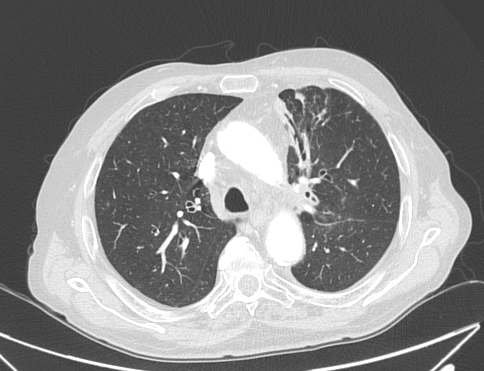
CT of the lungs, contrast-enhanced, series of five axial images, cranial to caudal, lung window (level -600, width 1600 HU).
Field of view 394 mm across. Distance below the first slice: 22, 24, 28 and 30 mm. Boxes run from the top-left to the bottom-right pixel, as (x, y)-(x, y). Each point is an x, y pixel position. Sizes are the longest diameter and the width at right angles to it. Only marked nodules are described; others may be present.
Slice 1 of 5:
No marked nodule on this slice.
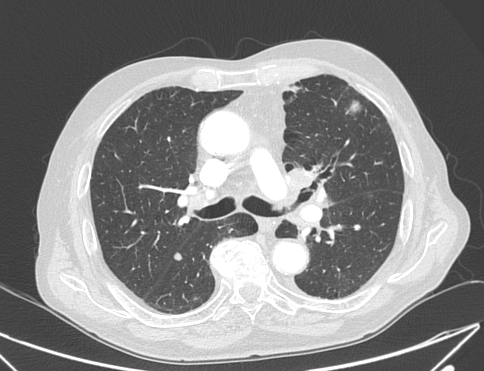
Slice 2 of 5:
A solid nodule is seen in the right lung, posterior, away from the chest wall; it measures about 7 mm on this slice. Its bounding box is (174, 253)-(182, 261).
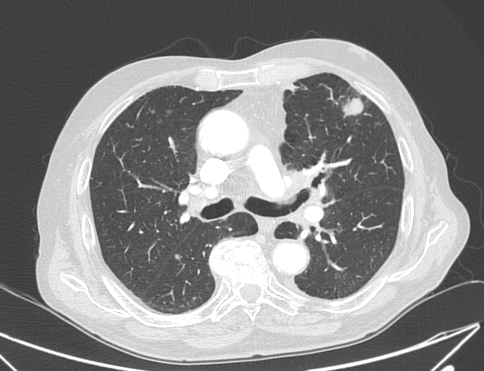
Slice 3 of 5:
There are two pulmonary nodules on this slice. (1) 4 mm solid nodule in the right lung, posteriorly, at (177, 256). (2) 17 by 15 mm solid mass in the left mid lung, anteriorly, within (345, 98)-(363, 115).
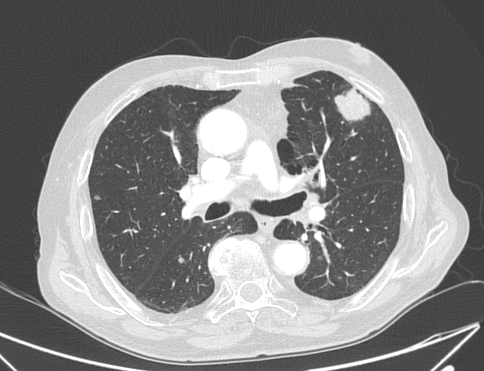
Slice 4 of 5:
Two nodules are seen on this slice. (1) 5 mm nodule in the right mid zone, posterior, away from the chest wall, at (181, 261). (2) Solid mass, 29 by 24 mm, in the left mid zone, anterior, within (336, 90)-(368, 120).
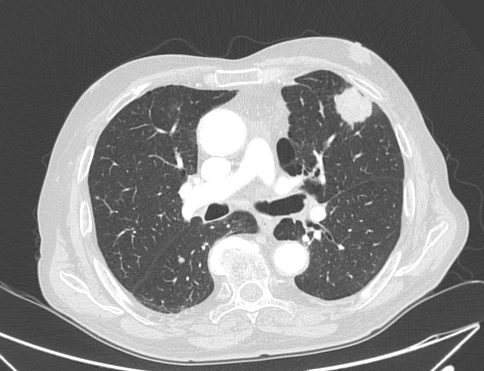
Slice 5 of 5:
Two lesions are seen on this slice. (1) Nodule, 4 mm, in the right mid lung, posteriorly, surrounded by aerated lung, at (181, 260). (2) 31 by 28 mm solid mass in the left mid zone, anterior, within (336, 89)-(370, 124).
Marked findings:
These slices show three lesions in both lungs.